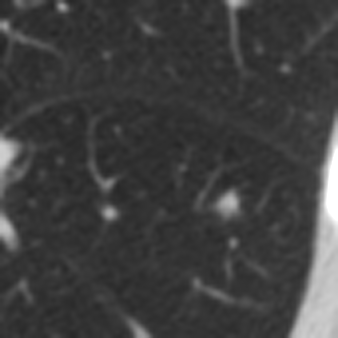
Chest CT, series of five enlarged axial images, cranial to caudal, lung window settings.
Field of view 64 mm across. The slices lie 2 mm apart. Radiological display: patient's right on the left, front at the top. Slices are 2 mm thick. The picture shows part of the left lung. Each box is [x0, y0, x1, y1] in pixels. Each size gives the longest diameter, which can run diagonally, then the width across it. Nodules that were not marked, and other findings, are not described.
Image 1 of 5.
A solid nodule is seen in the left lung; it measures about 4 mm on this slice. This slice passes near its upper edge. Its bounding box is [220, 196, 238, 214].
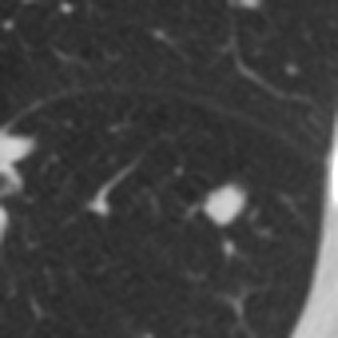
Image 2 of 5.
At this level it is about 8 by 6 mm. Position: [207, 184, 242, 226].
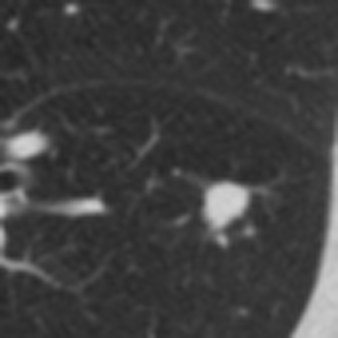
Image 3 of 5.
At this level it is about 10 by 8 mm. It lies within [207, 183, 249, 232].
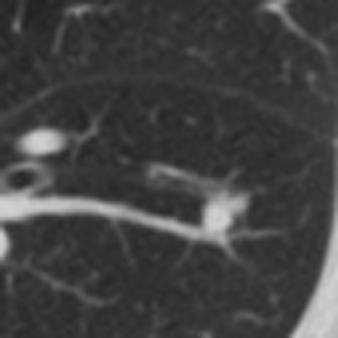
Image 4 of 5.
It measures about 6 mm on this slice. It is larger on the slices above. Position: [207, 207, 234, 234].
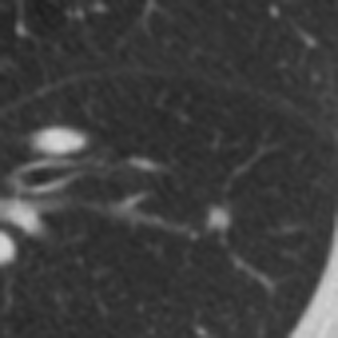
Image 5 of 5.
The nodule measures about 4 mm here. This slice passes near its lower edge. Position: [212, 211, 230, 226].
Summary: Solid nodule in the left lung, up to 10 mm on these images.